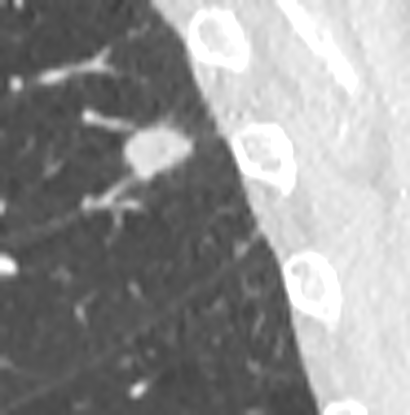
Chest CT, magnified sagittal reformat, lung window.
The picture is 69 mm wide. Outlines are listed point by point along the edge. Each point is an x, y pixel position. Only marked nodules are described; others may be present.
Findings: There is a solid nodule in the lung, measuring about 11 x 8 mm. It is of uniform soft-tissue density and hides the vessels within it. Its edge follows (189, 146) (169, 131) (151, 130) (129, 145) (128, 159) (143, 176) (154, 177) (166, 165) (187, 158).